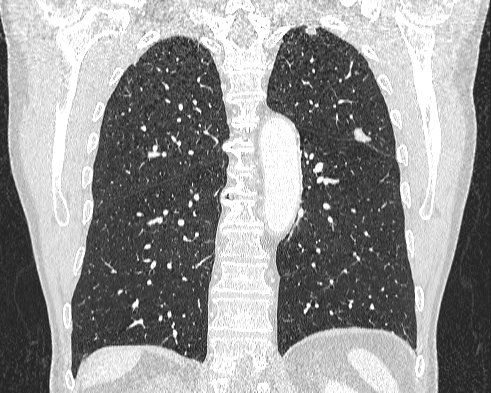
Thoracic CT with intravenous contrast, coronal reconstruction, lung window settings.
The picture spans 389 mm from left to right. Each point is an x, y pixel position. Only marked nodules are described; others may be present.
{"findings": "Two nodules are seen on this plane. (1) Solid lesion, 0.8 x 0.7 cm, in the left upper lobe, at (311, 30). (2) Solid pulmonary nodule, 1.4 x 0.9 cm, in the left lung, at (359, 135).", "impression": "Two pulmonary nodules in the left lung, the largest 1.4 cm on this plane."}